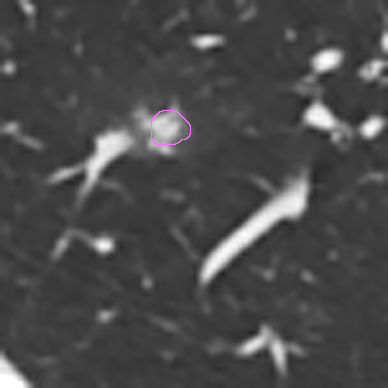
CT of the lungs, targeted axial slice, lung window settings.
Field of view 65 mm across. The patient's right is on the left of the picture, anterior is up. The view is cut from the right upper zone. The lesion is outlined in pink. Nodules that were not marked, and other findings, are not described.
There is a solid pulmonary nodule in the right upper lung, surrounded by aerated lung, measuring about 0.6 x 0.5 cm.